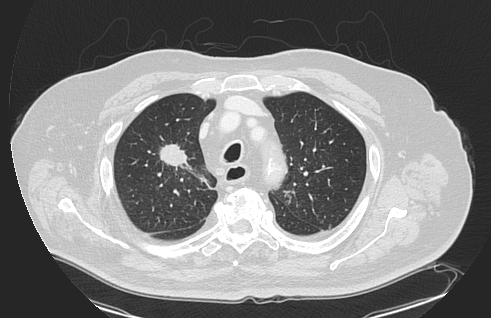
CT of the chest, an overview slice, then enlarged views.
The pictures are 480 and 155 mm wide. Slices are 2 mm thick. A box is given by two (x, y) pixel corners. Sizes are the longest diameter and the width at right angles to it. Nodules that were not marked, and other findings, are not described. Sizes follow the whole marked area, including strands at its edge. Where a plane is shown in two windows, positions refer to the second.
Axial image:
A solid mass is seen in the right upper lobe, away from the chest wall; it measures about 3.0 x 2.0 cm on this slice. Location on the image: (161, 145)-(188, 169).
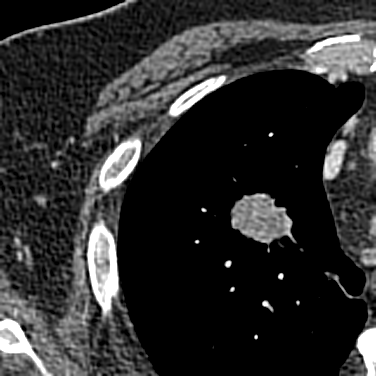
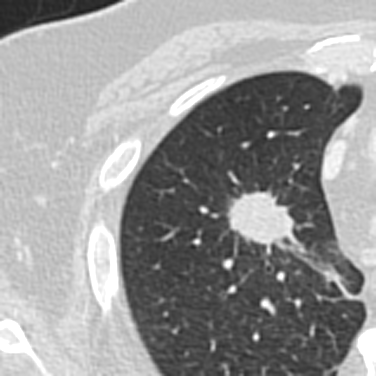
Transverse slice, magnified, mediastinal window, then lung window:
Solid mass in the lung, surrounded by aerated lung, about 3.0 x 2.0 cm. It is of uniform soft-tissue density and hides the vessels within it. On the soft-tissue window it remains visible, about 50 HU. It lies within (232, 194)-(296, 251).
Summary: Solid mass in the right upper lobe, up to 3.0 cm on these images.